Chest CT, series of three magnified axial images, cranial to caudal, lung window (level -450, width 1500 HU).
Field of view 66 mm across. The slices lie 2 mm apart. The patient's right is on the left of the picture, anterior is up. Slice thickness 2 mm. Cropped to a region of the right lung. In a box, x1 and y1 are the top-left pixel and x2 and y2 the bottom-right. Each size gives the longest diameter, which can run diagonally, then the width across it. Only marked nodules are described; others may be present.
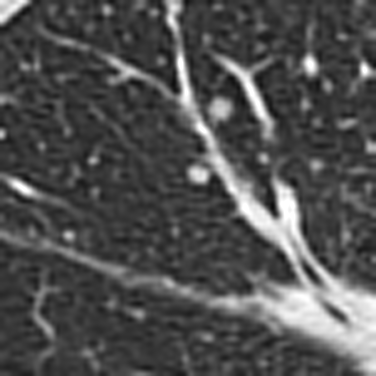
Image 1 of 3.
Two nodules are seen on this slice. (1) Nodule, 4 mm, in the right lung, away from the chest wall, within x1=188 y1=164 x2=212 y2=187. (2) Nodule, 5 mm, in the right lung, surrounded by aerated lung, within x1=208 y1=94 x2=236 y2=122.
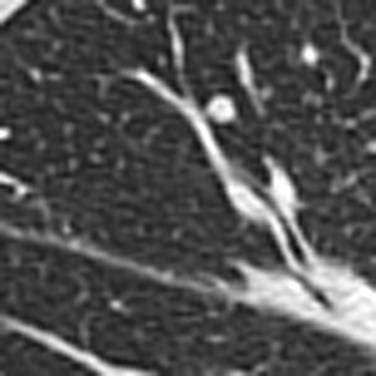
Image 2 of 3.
Nodule in the right lung, away from the chest wall, about 5 mm. Location on the image: x1=208 y1=99 x2=232 y2=127.
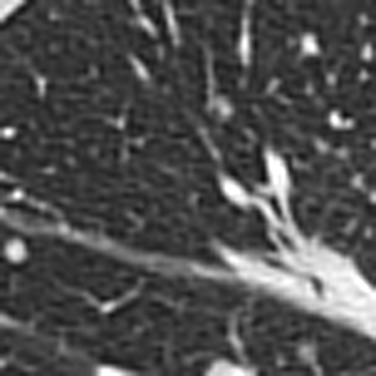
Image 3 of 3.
This slice shows a nodule of about 4 mm in the right lung. It is larger on the slices above. Position: x1=213 y1=99 x2=231 y2=117.
Impression: Multiple pulmonary nodules in the right lung.